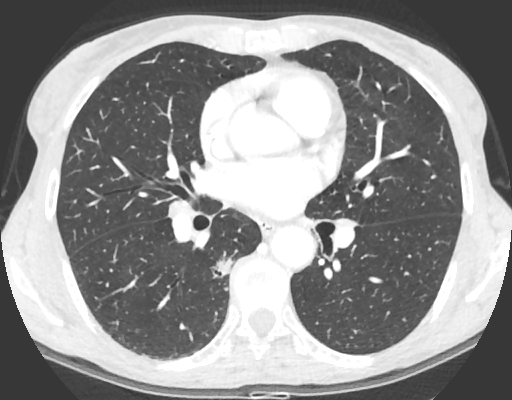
CT of the chest, contrast-enhanced, axial image, lung window (level -600, width 1500 HU).
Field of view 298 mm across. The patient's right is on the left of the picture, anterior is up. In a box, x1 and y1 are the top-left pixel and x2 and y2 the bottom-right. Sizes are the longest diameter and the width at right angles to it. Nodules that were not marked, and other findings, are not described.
Findings: This slice shows a nodule of about 12 x 9 mm in the mid zone of the right lung, against the mediastinum or hilum. Its bounding box is x1=217 y1=258 x2=232 y2=277.
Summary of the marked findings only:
Right mid lung: nodule, 12 mm.